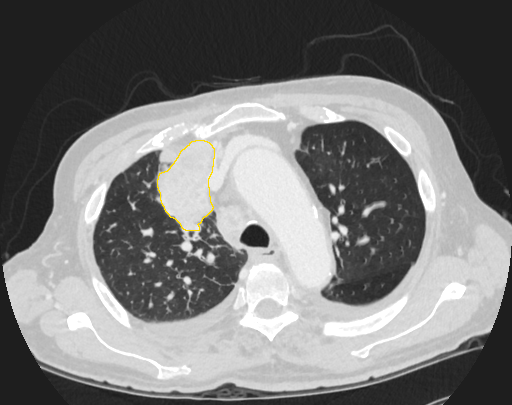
CT of the lungs with intravenous contrast, axial image at the level of the upper lung zones, lung window (level -450, width 1500 HU).
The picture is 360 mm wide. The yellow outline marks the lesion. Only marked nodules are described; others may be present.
FINDINGS: There is a solid mass in the upper zone of the right lung, anteriorly, measuring about 63 x 41 mm.